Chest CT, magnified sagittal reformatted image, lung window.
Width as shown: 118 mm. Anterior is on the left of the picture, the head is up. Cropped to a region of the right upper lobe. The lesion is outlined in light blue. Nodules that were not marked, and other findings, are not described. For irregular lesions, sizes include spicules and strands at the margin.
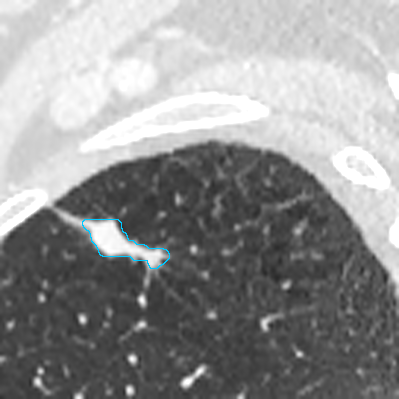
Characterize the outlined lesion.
Solid lung nodule in the right upper lobe, about 27 by 11 mm.
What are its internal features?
It is of uniform soft-tissue density and hides the vessels within it.